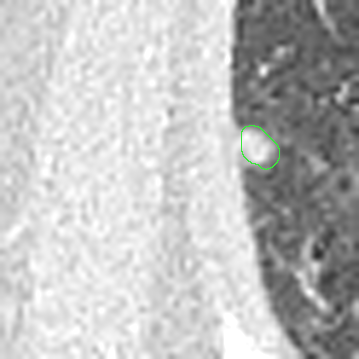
CT of the chest, transverse slice, magnified, lung window settings.
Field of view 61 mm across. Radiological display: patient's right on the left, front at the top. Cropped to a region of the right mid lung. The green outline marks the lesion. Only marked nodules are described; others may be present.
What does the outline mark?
There is a solid nodule in the right mid zone, measuring about 8 x 5 mm.